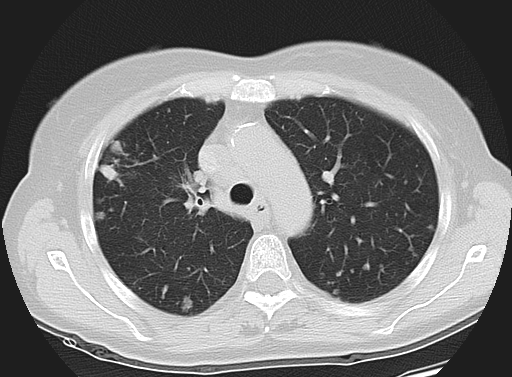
CT of the lungs, seven axial slices from top to bottom, lung window.
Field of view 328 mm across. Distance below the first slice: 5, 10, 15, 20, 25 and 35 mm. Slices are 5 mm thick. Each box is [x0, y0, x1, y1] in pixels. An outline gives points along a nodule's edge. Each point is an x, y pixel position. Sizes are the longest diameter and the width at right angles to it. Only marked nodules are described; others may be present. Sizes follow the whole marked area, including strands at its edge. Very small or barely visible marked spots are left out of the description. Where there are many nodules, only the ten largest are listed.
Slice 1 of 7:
This slice shows 11 pulmonary nodules. (1) Nodule, 6 mm, in the upper zone of the right lung, abutting the pleura, within [96, 211, 104, 220]. (2) 10 x 8 mm nodule in the right upper lung, anteriorly, in contact with the chest wall pleura, within [110, 140, 121, 153]. (3) 11 x 9 mm nodule in the upper zone of the right lung, posterior, peripheral, within [180, 294, 193, 311]. (4) Nodule, 5 mm, in the left upper lung, posteriorly, against the mediastinum or hilum, within [332, 290, 338, 295]. (5) 4 mm nodule in the upper zone of the left lung, posterior, at (339, 273). (6) 4 mm nodule in the upper zone of the left lung, posteriorly, away from the chest wall, at (353, 270). (7) 6 mm nodule in the upper zone of the left lung, posteriorly, surrounded by aerated lung, within [362, 263, 370, 270]. (8) Nodule, 3 mm, in the left upper zone, posterior, at (380, 266). (9) 3 mm nodule in the left upper zone, away from the chest wall, at (405, 182). (10) 5 x 3 mm nodule in the left upper lung, in contact with the chest wall pleura, within [427, 225, 433, 230].
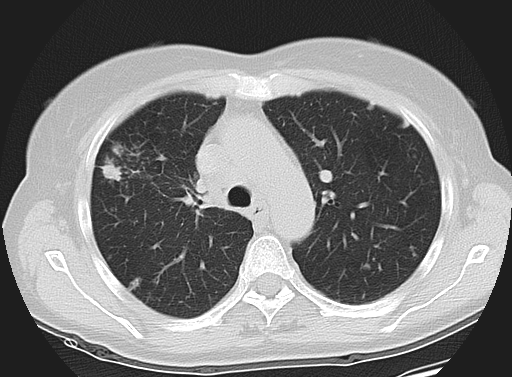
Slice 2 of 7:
This slice shows at least seven nodules. (1) Nodule, 10 x 8 mm, in the upper zone of the right lung, anteriorly, abutting the pleura, within [112, 142, 123, 156]. (2) 10 x 6 mm nodule in the right upper zone, posterior, within [130, 278, 140, 290]. (3) Nodule, 5 mm, in the right upper zone, surrounded by aerated lung, within [159, 156, 165, 161]. (4) Nodule, 5 mm, in the left upper lung, posteriorly, away from the chest wall, within [363, 263, 371, 268]. (5) Nodule, 5 mm, in the left upper lung, anterior, within [368, 104, 374, 109]. (6) Nodule, 5 mm, in the left upper lung, anteriorly, within [403, 121, 409, 128]. (7) 8 x 4 mm cluster of touching nodules or irregular nodule in the left upper lung, posteriorly, peripheral, within [411, 246, 417, 257].
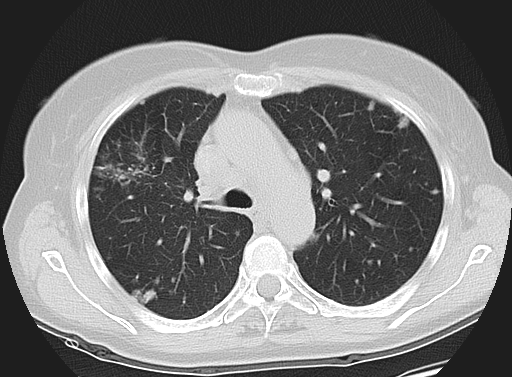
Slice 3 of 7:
There are nine pulmonary nodules on this slice. (1) 4 mm nodule in the right upper zone, anteriorly, abutting the pleura, at (142, 103). (2) Nodule, 15 x 10 mm, in the right upper lung, posteriorly, in contact with the chest wall pleura, outline 132,295 144,303 155,296 155,292 152,289 147,289 143,293 138,289 133,289. (3) 5 mm nodule in the right upper lung, posterior, away from the chest wall, at (158, 278). (4) 4 mm nodule in the right upper lung, posteriorly, surrounded by aerated lung, at (173, 279). (5) Nodule, 4 mm, in the left upper zone, posterior, at (370, 262). (6) 6 mm nodule in the left upper zone, anteriorly, within [368, 101, 375, 110]. (7) 9 x 7 mm nodule in the left upper lung, anteriorly, abutting the pleura, within [399, 117, 410, 127]. (8) Nodule, 4 mm, in the left upper zone, posteriorly, at (411, 249). (9) Nodule, 5 mm, in the left upper zone, within [432, 189, 439, 194].
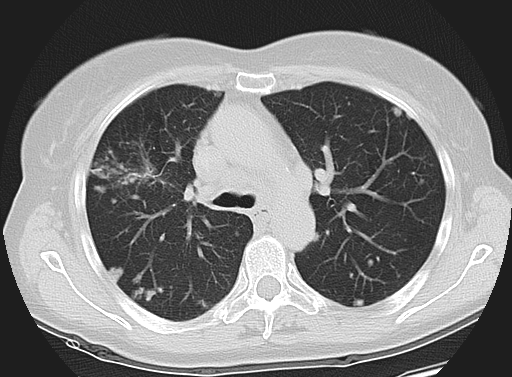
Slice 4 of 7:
At least 12 nodules are seen on this slice. (1) Nodule, 7 x 4 mm, in the right lung, within [97, 172, 106, 179]. (2) Nodule, 8 x 5 mm, in the right lung, subpleural, within [95, 186, 107, 193]. (3) Nodule, 10 x 9 mm, in the right lung, posterior, against the costal pleura, outline 110,268 108,272 113,279 117,281 123,274 123,270 121,268. (4) Cluster of touching nodules or irregular nodule, 11 x 6 mm, in the right lung, within [110, 163, 127, 172]. (5) 10 x 4 mm irregular nodule or cluster of touching nodules in the right lung, outline 137,178 135,177 132,178 129,182 125,181 122,183 127,185 130,181 131,183 133,183. (6) Nodule, 8 x 5 mm, in the right lung, posteriorly, close to the pleura, within [133, 274, 141, 285]. (7) Irregular nodule or cluster of touching nodules, 13 x 10 mm, in the upper zone of the right lung, posterior, outline 135,297 138,295 144,295 146,301 148,301 155,293 152,291 145,291 145,288 140,288 137,292 135,292. (8) 6 x 3 mm nodule in the upper zone of the left lung, posteriorly, at (370, 261). (9) Nodule, 6 mm, in the left lung, anterior, abutting the pleura, within [394, 107, 401, 117]. (10) Nodule, 5 x 3 mm, in the left upper zone, anterior, at (408, 117).
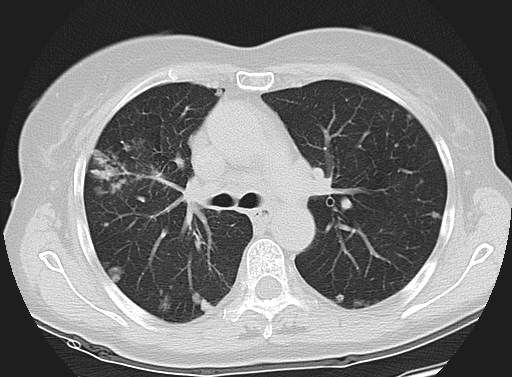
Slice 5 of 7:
At least 12 nodules are seen on this slice. (1) 22 x 16 mm irregular nodule or cluster of touching nodules in the right lung, outline 96,149 92,157 103,168 101,170 92,169 89,172 101,181 118,174 119,170 116,168 105,166 108,163 108,157. (2) Nodule, 11 x 10 mm, in the right lung, posteriorly, in contact with the chest wall pleura, outline 108,270 108,273 113,276 113,280 121,280 121,274 124,272 121,267 114,267. (3) Irregular nodule or cluster of touching nodules, 14 x 6 mm, in the right lung, away from the chest wall, outline 126,178 120,179 116,185 113,185 112,194 115,194 117,188 121,189 121,185 124,184. (4) 5 mm nodule in the right lung, anterior, within [123, 145, 130, 152]. (5) 10 x 7 mm nodule in the right lung, posterior, within [161, 296, 170, 311]. (6) 15 x 8 mm nodule in the right lung, posteriorly, outline 194,295 194,304 199,305 201,310 207,311 212,308 197,293. (7) Nodule, 6 mm, in the right lung, anteriorly, within [214, 89, 223, 97]. (8) 7 mm nodule in the left lung, posteriorly, within [336, 293, 344, 303]. (9) 5 mm nodule in the left upper lung, anterior, within [406, 114, 412, 120]. (10) 6 x 4 mm nodule in the left lung, within [431, 213, 439, 219].
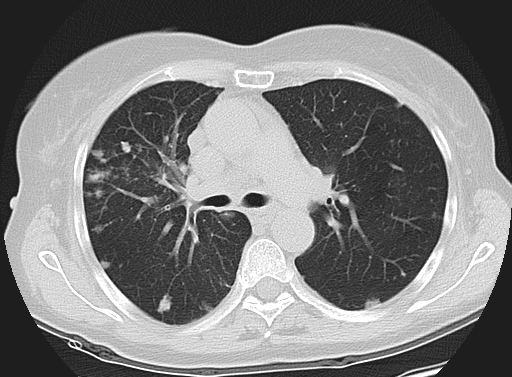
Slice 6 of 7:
This slice shows at least nine nodules. (1) 4 mm nodule in the mid zone of the right lung, at (90, 194). (2) 12 x 6 mm nodule in the right lung, outline 105,174 103,171 100,171 95,174 89,174 87,178 93,181 97,181 100,179 104,179. (3) Nodule, 6 mm, in the right lung, subpleural, within [95, 190, 101, 199]. (4) 12 x 8 mm nodule in the right lung, outline 91,151 92,156 100,162 105,163 107,161 102,156 102,150. (5) Nodule, 6 mm, in the mid zone of the right lung, close to the pleura, within [95, 225, 102, 233]. (6) Nodule, 6 mm, in the right lung, posteriorly, within [101, 261, 109, 270]. (7) Nodule, 9 mm, in the right lung, anteriorly, away from the chest wall, within [121, 141, 131, 154]. (8) Nodule, 14 x 8 mm, in the right lung, posteriorly, close to the pleura, within [159, 293, 172, 314]. (9) 9 x 5 mm nodule in the right lung, posteriorly, within [201, 300, 212, 310].
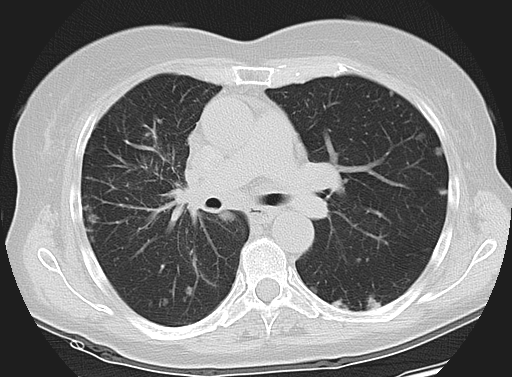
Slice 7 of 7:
At least ten nodules are seen on this slice. (1) 4 x 2 mm nodule in the mid zone of the right lung, at (86, 208). (2) 11 x 6 mm cluster of touching nodules or irregular nodule in the right mid lung, within [88, 207, 97, 223]. (3) 5 mm nodule in the right mid zone, posteriorly, within [163, 298, 169, 306]. (4) 3 mm nodule in the right mid lung, posteriorly, at (185, 300). (5) Nodule, 6 mm, in the mid zone of the right lung, posterior, surrounded by aerated lung, within [185, 286, 192, 295]. (6) Nodule, 12 x 8 mm, in the mid zone of the right lung, abutting the mediastinal or hilar structures, outline 217,215 226,223 232,222 235,217 234,213 229,211 222,212. (7) Nodule, 6 x 4 mm, in the left mid lung, posteriorly, against the mediastinum or hilum, within [311, 286, 317, 293]. (8) Nodule, 4 mm, in the left mid lung, anteriorly, against the costal pleura, at (391, 93). (9) 8 x 6 mm nodule in the left mid zone, abutting the pleura, within [435, 146, 442, 156]. (10) Nodule, 6 mm, in the left mid lung, abutting the pleura, within [440, 189, 448, 195].
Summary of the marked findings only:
Multiple pulmonary nodules in both lungs.